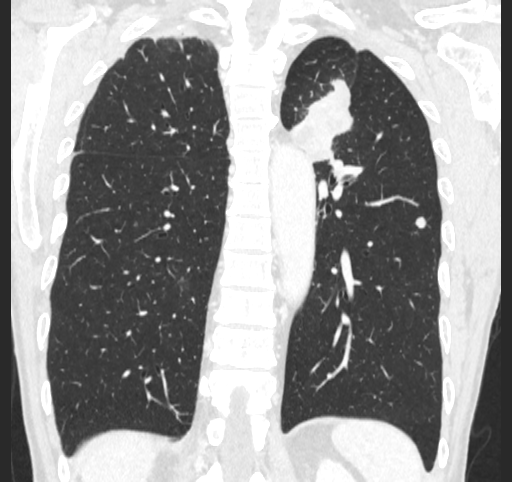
Thoracic CT with intravenous contrast, coronal reformatted image, lung window.
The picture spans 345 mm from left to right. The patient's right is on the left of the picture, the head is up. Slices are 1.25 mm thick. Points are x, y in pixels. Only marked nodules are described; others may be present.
Findings: There are two pulmonary lesions on this plane. (1) 5.8 x 3.7 cm solid mass in the left upper lobe, at (325, 119). (2) Solid nodule, 0.8 x 0.7 cm, in the left mid zone, at (421, 221).
Conclusion: Multiple pulmonary lesions in the left lung, up to 5.8 cm here.